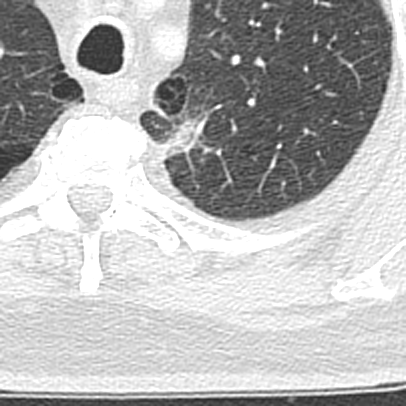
Thoracic CT, targeted transverse slice, lung window settings.
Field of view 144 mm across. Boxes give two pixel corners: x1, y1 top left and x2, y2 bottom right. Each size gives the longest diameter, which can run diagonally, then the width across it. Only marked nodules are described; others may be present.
FINDINGS: There is a solid nodule in the lung, measuring about 18 by 7 mm. Location on the image: x1=161 y1=119 x2=200 y2=158.